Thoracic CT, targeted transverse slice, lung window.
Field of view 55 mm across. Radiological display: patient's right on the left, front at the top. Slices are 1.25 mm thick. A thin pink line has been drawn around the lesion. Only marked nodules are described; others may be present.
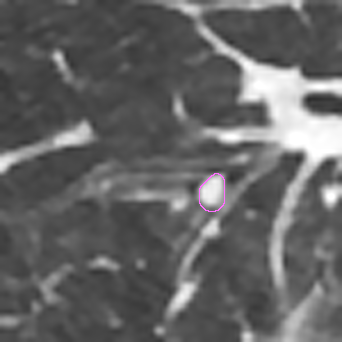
Solid nodule in the lung, away from the chest wall, about 6 x 4 mm. It is of uniform soft-tissue density and hides the vessels within it.